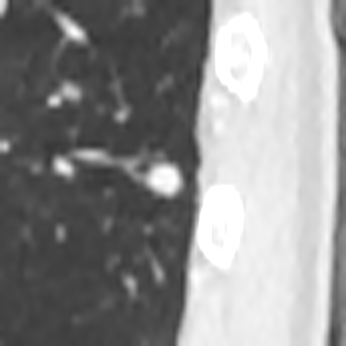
Thoracic CT, magnified sagittal reformatted image, lung window settings.
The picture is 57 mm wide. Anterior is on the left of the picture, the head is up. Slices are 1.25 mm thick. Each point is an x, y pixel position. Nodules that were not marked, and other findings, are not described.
- Findings: There is a nodule in the lung, measuring about 5 mm.
- Position: (167, 182).
- Impression: Nodule in the lung, 5 mm.